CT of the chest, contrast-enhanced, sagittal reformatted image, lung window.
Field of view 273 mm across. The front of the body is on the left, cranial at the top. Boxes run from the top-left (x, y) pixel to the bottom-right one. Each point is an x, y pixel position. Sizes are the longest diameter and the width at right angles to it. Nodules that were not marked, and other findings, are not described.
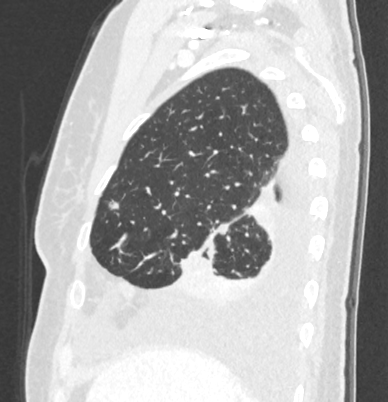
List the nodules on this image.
This plane shows three pulmonary nodules. (1) 0.7 x 0.5 cm solid nodule, anterior, within (110, 203) to (119, 208). (2) 0.8 x 0.8 cm solid nodule, within (207, 244) to (215, 253). (3) Solid nodule, 0.3 x 0.3 cm, posteriorly, at (262, 189).